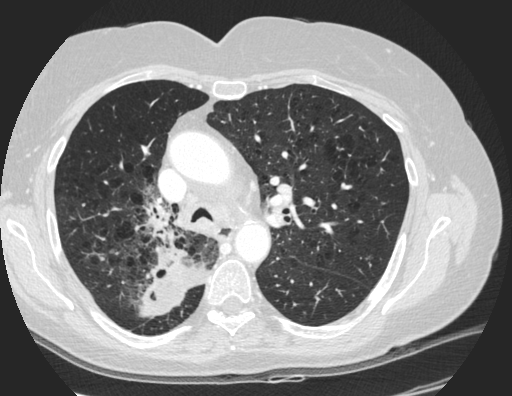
Chest CT, contrast-enhanced, whole-chest slice followed by magnified views.
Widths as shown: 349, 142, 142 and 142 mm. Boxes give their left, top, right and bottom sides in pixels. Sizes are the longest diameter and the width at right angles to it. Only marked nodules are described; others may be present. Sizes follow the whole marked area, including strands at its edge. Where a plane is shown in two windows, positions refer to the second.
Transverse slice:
There is a lobulated or irregular solid mass in the right lung, posteriorly, measuring about 81 by 47 mm. Position: left=141, top=198, right=209, bottom=315.
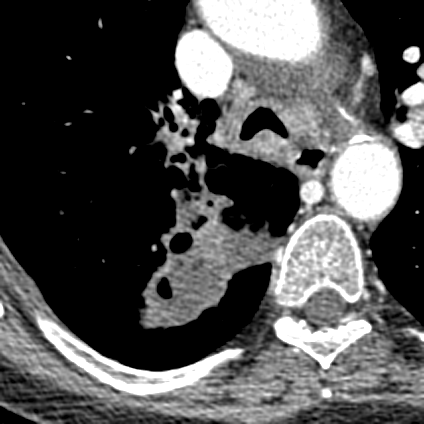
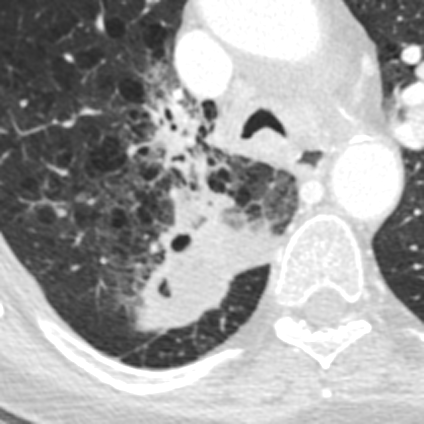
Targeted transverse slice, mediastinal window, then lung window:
This slice shows an irregular solid mass of about 81 by 47 mm in the right lung. It contains a lucency, either an air bronchogram or cavitation. It lies within left=140, top=89, right=278, bottom=328.
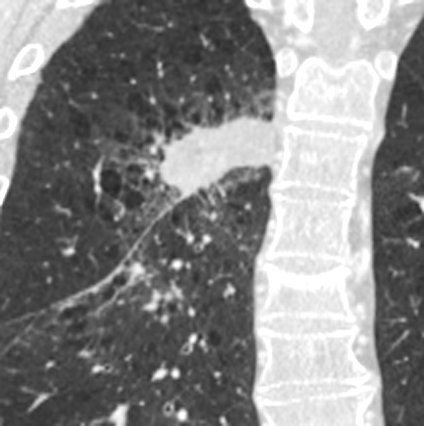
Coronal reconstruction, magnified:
This plane shows a solid mass of about 42 by 20 mm in the right lung. Location on the image: left=161, top=119, right=279, bottom=196.
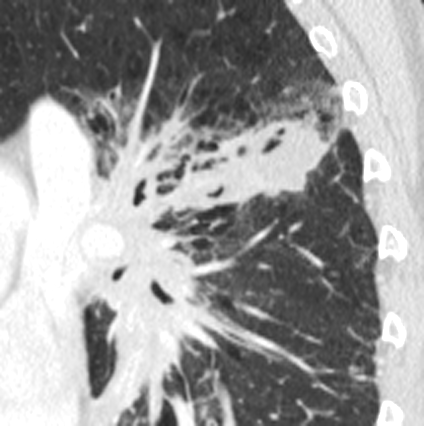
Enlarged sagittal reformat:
There is a solid mass in the right lung, measuring about 59 by 25 mm. Its bounding box is left=162, top=122, right=327, bottom=205.
Summary: Solid mass in the right lung. It measures 81 by 47 mm on its widest slice and 37 mm from top to bottom, volume about 23 mL.